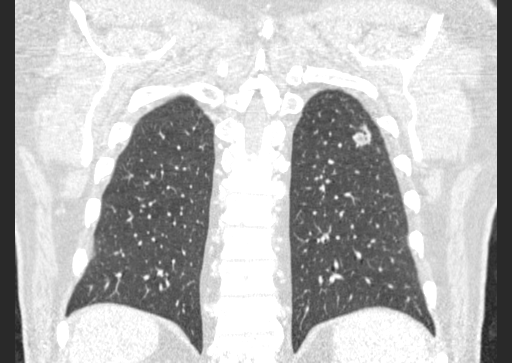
CT of the chest, coronal reconstruction, lung window settings.
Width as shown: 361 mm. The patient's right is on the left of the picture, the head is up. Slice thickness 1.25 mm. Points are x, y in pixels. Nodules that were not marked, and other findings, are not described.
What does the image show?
There is a solid nodule in the left lung, measuring about 14 by 13 mm.
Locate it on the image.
Position: (363, 136).